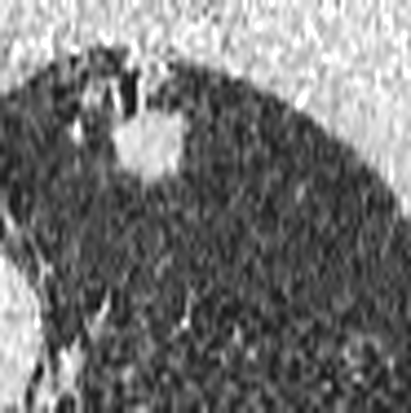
CT of the lungs, coronal reformat, magnified, lung window settings.
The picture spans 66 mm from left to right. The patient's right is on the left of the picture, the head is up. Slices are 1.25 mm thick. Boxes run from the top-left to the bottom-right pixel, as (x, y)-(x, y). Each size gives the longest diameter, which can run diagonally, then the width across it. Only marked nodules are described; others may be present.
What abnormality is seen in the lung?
There is a solid nodule in the lung, measuring about 12 by 12 mm.
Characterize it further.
It is dense throughout, with no ground-glass part.
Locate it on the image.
It lies within (111, 109)-(187, 178).